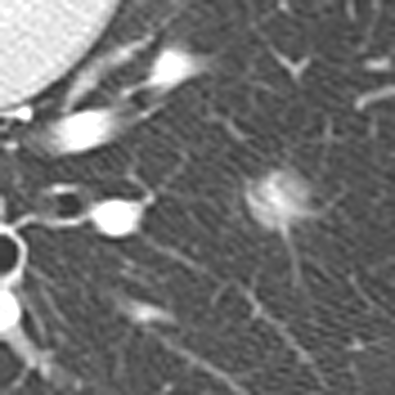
Thoracic CT, axial image, magnified, lung window (level -600, width 1600 HU).
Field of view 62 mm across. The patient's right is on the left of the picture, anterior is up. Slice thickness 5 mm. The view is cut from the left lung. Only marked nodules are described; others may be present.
On this image: A solid nodule is seen in the left lung, away from the chest wall; it measures about 11 by 10 mm on this slice.
IMPRESSION: Solid nodule in the left lung, 11 mm.